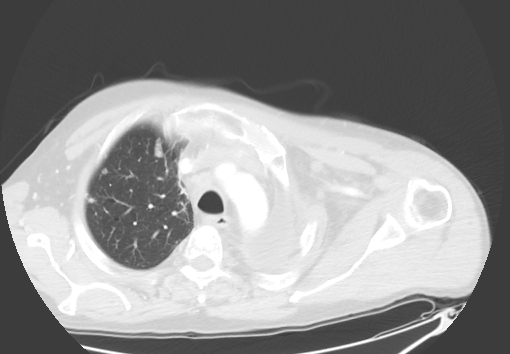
Thoracic CT, series of six axial images, cranial to caudal, lung window (level -600, width 1600 HU).
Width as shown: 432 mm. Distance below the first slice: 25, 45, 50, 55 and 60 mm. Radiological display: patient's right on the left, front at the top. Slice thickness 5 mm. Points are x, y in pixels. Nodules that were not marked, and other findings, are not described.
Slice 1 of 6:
This slice shows two pulmonary nodules. (1) 0.6 x 0.5 cm nodule in the right lung, in contact with the chest wall pleura, at (91, 200). (2) Nodule, 0.5 x 0.5 cm, in the right lung, close to the pleura, at (105, 171).
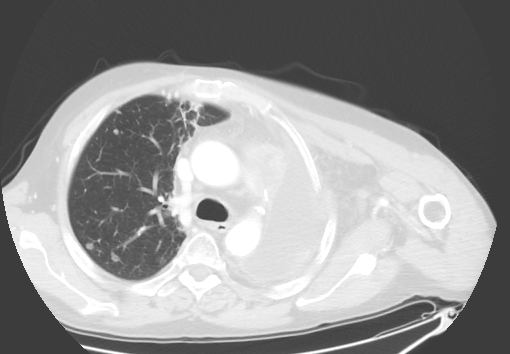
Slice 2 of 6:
Three nodules are seen on this slice. (1) Nodule, 0.7 x 0.6 cm, in the right lung, posteriorly, close to the pleura, at (89, 246). (2) 1.0 x 0.6 cm nodule in the right lung, posterior, peripheral, at (114, 257). (3) Nodule, 0.5 x 0.5 cm, in the right lung, anteriorly, at (116, 132).
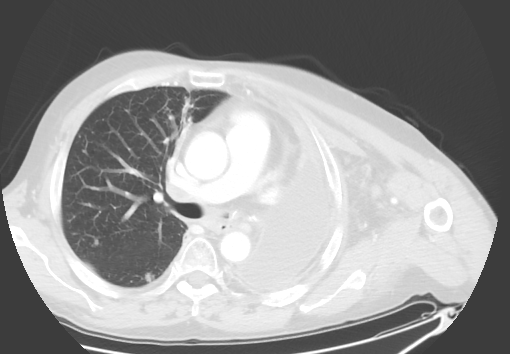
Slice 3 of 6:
There are two pulmonary nodules on this slice. (1) 0.5 x 0.5 cm nodule in the right lung, posterior, at (97, 242). (2) 0.8 x 0.7 cm nodule, posterior, in contact with the chest wall pleura, at (149, 277).
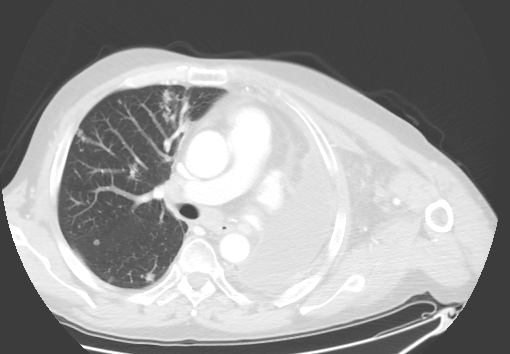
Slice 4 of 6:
There are two pulmonary nodules on this slice. (1) 0.6 x 0.5 cm nodule in the right lung, posterior, at (96, 242). (2) 0.8 x 0.7 cm nodule, posteriorly, abutting the pleura, at (150, 277).
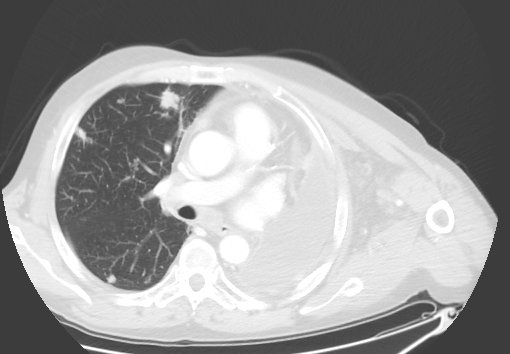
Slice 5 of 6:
Four nodules are seen on this slice. (1) 1.2 x 0.8 cm nodule in the right lung, anteriorly, abutting the pleura, at (81, 133). (2) Nodule, 0.8 x 0.8 cm, in the right lung, posterior, in contact with the chest wall pleura, at (112, 279). (3) 0.6 x 0.3 cm nodule in the right lung, anteriorly, at (119, 101). (4) Solid nodule, 1.9 x 1.9 cm, anterior, peripheral, at (170, 100).
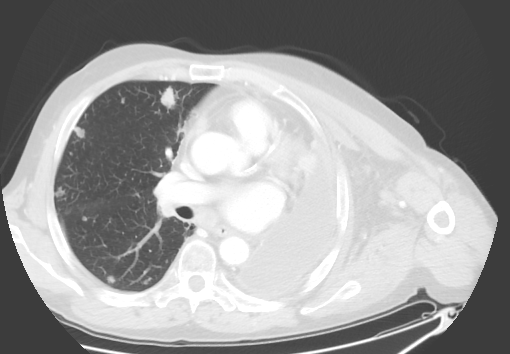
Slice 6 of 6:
Five nodules are seen on this slice. (1) Nodule, 0.9 x 0.7 cm, in the right lung, against the costal pleura, at (61, 193). (2) Nodule, 1.1 x 0.9 cm, in the right lung, anterior, abutting the pleura, at (80, 132). (3) Nodule, 0.5 x 0.4 cm, in the right lung, surrounded by aerated lung, at (85, 218). (4) 0.7 x 0.6 cm nodule in the right lung, posterior, in contact with the chest wall pleura, at (110, 278). (5) Solid nodule, 1.9 x 1.2 cm, anterior, close to the pleura, at (169, 98).
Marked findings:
Multiple pulmonary nodules.